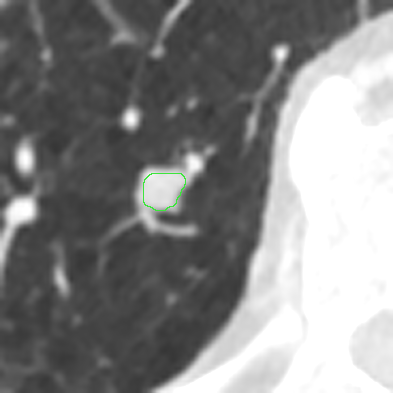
CT of the chest, axial image, magnified, lung window.
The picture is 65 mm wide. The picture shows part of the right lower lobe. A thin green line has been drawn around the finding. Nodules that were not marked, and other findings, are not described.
This slice shows a solid pulmonary nodule of about 7 mm in the right lower lobe, away from the chest wall. It is dense throughout, with no ground-glass part.